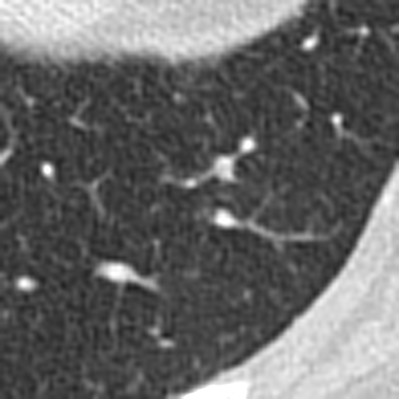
CT of the lungs, targeted transverse slice, lung window settings.
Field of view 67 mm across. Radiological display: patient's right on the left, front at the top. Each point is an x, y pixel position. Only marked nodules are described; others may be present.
A nodule is seen in the lung, away from the chest wall; it measures about 5 mm on this slice. Location on the image: (226, 172).